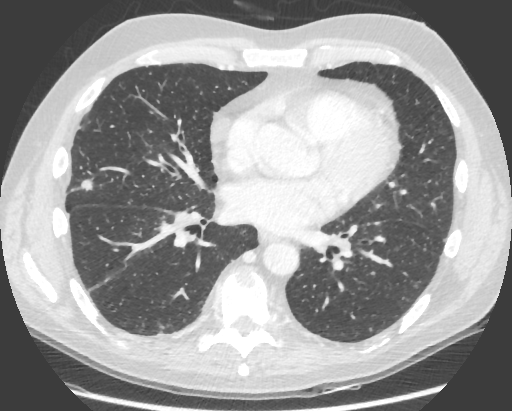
Chest CT with intravenous contrast, transverse slice, lung window (level -600, width 1600 HU).
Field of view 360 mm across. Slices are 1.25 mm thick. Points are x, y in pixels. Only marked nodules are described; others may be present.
FINDINGS: A solid pulmonary nodule is seen in the right lung, close to the pleura; it measures about 9 mm on this slice. Location on the image: (88, 185).